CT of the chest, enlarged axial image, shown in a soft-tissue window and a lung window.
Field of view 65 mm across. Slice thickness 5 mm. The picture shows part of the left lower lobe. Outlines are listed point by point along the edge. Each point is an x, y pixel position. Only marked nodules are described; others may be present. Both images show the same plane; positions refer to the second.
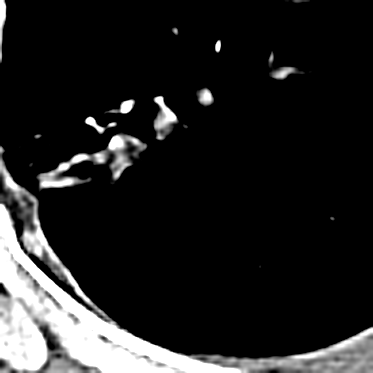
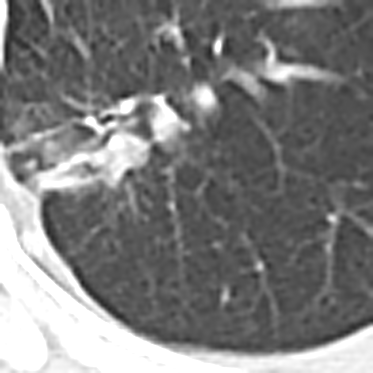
Findings: There are two pulmonary nodules on this slice. (1) 0.8 x 0.7 cm solid lung nodule in the left lung, outline 116,137 110,145 110,174 115,181 129,182 147,150 134,137. (2) Solid lung nodule, 0.8 x 0.6 cm, in the left lower lobe, away from the chest wall, outline 161,107 156,113 156,145 173,147 189,116 177,107.
IMPRESSION: Multiple pulmonary nodules, up to 0.8 cm here.